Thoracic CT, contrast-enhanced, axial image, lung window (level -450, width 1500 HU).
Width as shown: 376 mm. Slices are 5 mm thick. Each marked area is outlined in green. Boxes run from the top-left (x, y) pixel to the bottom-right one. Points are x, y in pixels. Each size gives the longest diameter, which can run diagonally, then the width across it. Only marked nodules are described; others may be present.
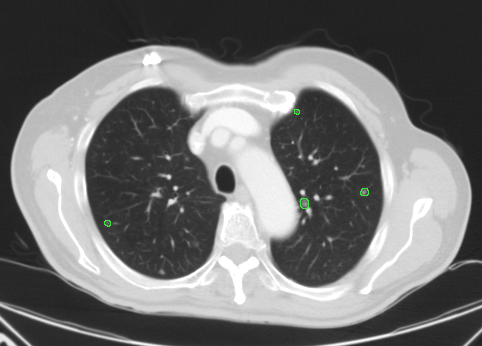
FINDINGS: Four nodules are seen on this slice. (1) 4 mm nodule in the right upper lung, peripheral, at (107, 222). (2) 3 mm nodule in the left upper zone, anteriorly, at (296, 111). (3) Nodule, 7 mm, in the left upper lung, within (301, 199) to (307, 207). (4) 5 mm nodule in the left upper zone, within (361, 189) to (367, 194).
Impression: Multiple pulmonary nodules in both lungs, up to 7 mm here.